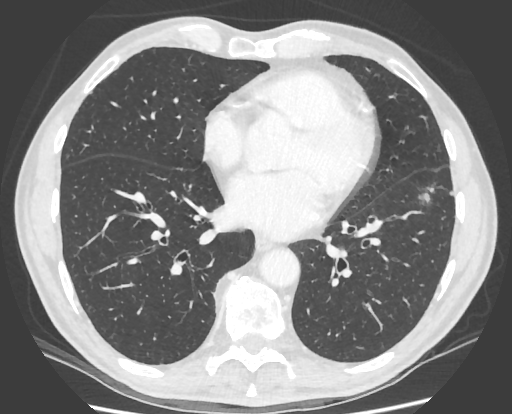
CT of the lungs, whole-chest slice followed by magnified views.
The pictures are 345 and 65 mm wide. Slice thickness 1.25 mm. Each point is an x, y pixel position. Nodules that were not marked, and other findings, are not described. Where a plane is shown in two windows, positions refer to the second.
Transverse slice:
Two nodules are seen on this slice. (1) 0.9 x 0.7 cm solid nodule in the lower zone of the left lung, at (425, 197). (2) 0.5 x 0.4 cm nodule in the lower zone of the left lung, in contact with the chest wall pleura, at (451, 193).
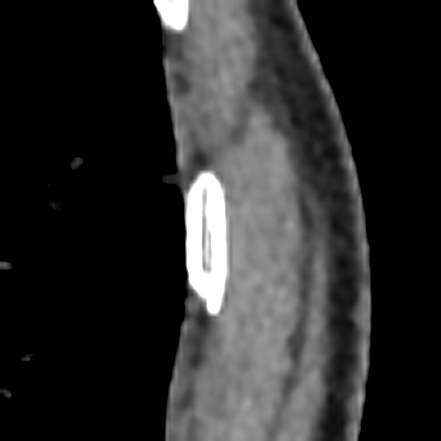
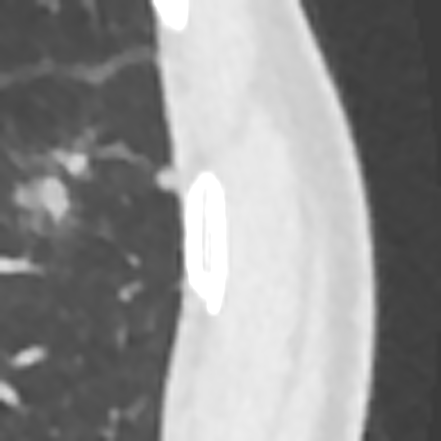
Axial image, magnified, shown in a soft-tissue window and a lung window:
There are two pulmonary nodules on this slice. (1) Solid nodule, 0.9 x 0.7 cm, at (45, 196). (2) Nodule, 0.5 x 0.4 cm, against the costal pleura, at (166, 179).
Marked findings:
These slices show two nodules in the left lung.